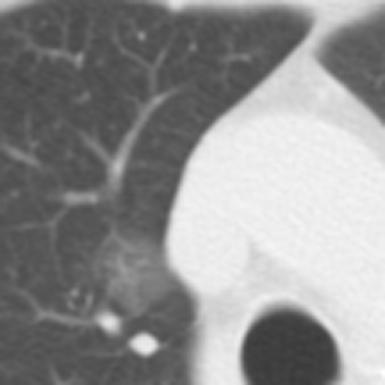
CT of the lungs, magnified axial image, lung window.
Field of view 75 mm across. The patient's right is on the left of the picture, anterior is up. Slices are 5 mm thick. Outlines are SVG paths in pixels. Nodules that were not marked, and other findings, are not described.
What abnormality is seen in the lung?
A nodule is seen in the lung; it measures about 1.5 x 1.4 cm on this slice.
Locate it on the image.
Its outline runs through M128 242L111 254L103 281L125 312L144 316L173 298L174 278L165 256L153 244Z.